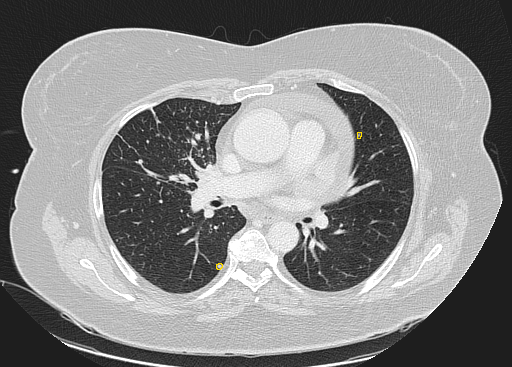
CT of the chest, axial image at the level of the middle lung zones, lung window (level -450, width 1500 HU).
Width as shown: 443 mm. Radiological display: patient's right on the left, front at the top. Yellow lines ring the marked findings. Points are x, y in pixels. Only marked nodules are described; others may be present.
FINDINGS: This slice shows two pulmonary nodules. (1) Nodule, 0.4 x 0.4 cm, in the mid zone of the right lung, posteriorly, against the mediastinum or hilum, at (219, 266). (2) 0.4 x 0.3 cm nodule in the left mid zone, anteriorly, at (359, 134).
IMPRESSION: Multiple pulmonary nodules in both lungs, up to 0.4 cm here.